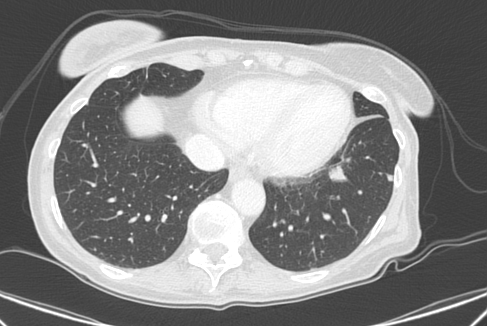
CT of the chest, whole-chest slice followed by magnified views.
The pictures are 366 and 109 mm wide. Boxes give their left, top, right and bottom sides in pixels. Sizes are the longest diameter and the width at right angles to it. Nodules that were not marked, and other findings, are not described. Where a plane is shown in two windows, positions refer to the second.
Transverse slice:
This slice shows at least three nodules. (1) Solid nodule, 19 x 14 mm, in the left lower zone, within left=328, top=164, right=351, bottom=182. (2) Solid nodule, 5 mm, in the lower zone of the left lung, within left=345, top=157, right=351, bottom=163. (3) 7 mm cluster of touching nodules or irregular nodule in the lower zone of the left lung, in contact with the chest wall pleura, within left=385, top=174, right=392, bottom=182.
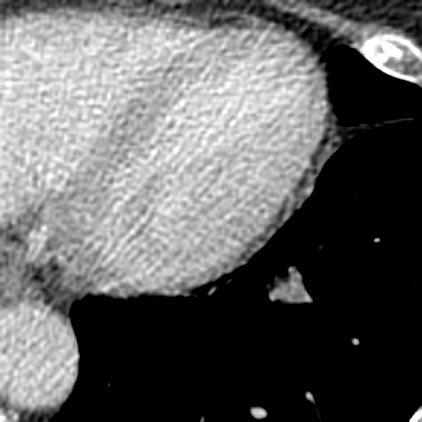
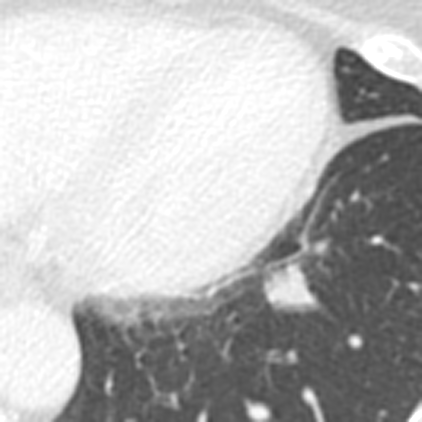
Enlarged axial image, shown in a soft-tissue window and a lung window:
There are two pulmonary nodules on this slice. (1) 19 x 14 mm solid nodule in the left lower zone, within left=262, top=259, right=329, bottom=313. (2) 5 mm solid nodule in the left lower zone, within left=313, top=239, right=331, bottom=258.
Summary: These slices show multiple nodules in the left lung.